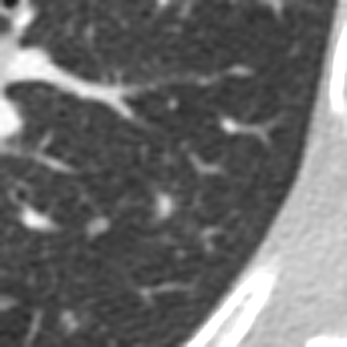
Thoracic CT, magnified axial slice, lung window settings.
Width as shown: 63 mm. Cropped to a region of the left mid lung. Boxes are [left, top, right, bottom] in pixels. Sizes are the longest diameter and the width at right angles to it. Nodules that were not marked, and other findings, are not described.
On this image: There is a solid pulmonary nodule in the mid zone of the left lung, measuring about 6 by 4 mm. This slice passes near its lower edge. Its bounding box is [158, 190, 177, 221].